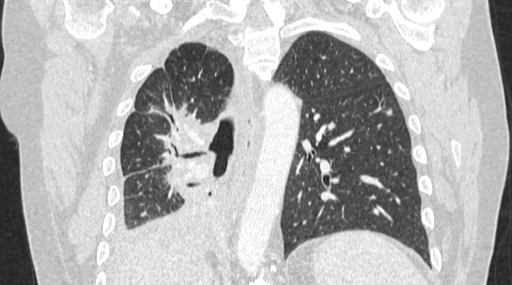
CT of the chest with intravenous contrast, coronal reformat, lung window settings.
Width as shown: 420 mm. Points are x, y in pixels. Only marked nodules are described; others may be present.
- Findings: A solid nodule is seen in the left lung; it measures about 5 mm on this plane.
- Position: It lies at (390, 113).